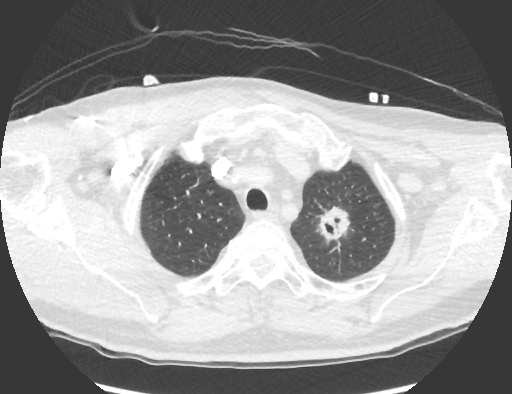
Chest CT with intravenous contrast, an overview slice, then enlarged views.
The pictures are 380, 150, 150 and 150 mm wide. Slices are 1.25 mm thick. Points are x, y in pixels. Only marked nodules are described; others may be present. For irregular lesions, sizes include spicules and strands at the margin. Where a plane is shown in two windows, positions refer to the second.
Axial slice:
This slice shows a solid mass of about 27 by 25 mm in the left upper lobe, away from the chest wall. Position: (334, 223).
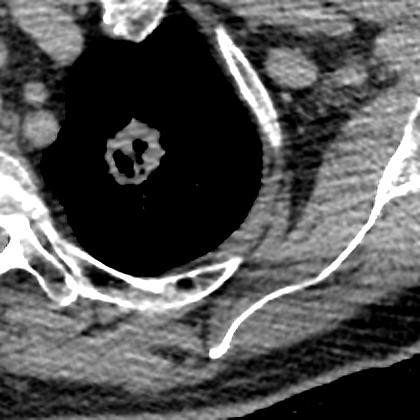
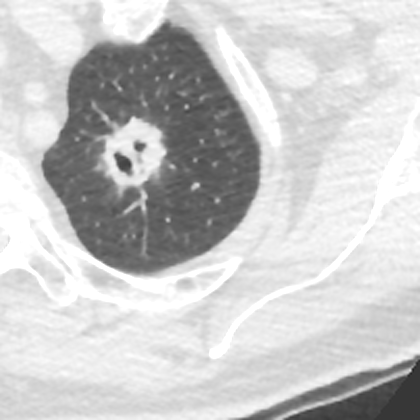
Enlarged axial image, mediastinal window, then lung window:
At this level it is about 27 by 25 mm. It contains a lucency, either an air bronchogram or cavitation.
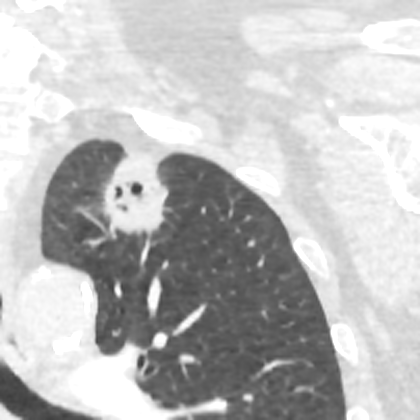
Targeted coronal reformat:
About 35 by 29 mm here.
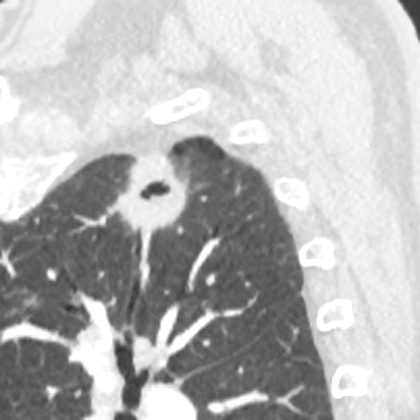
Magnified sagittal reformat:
The mass measures about 37 by 31 mm here.
Impression: Solid mass in the left upper lobe. It is 27 by 25 mm at its widest and spans 34 mm craniocaudally.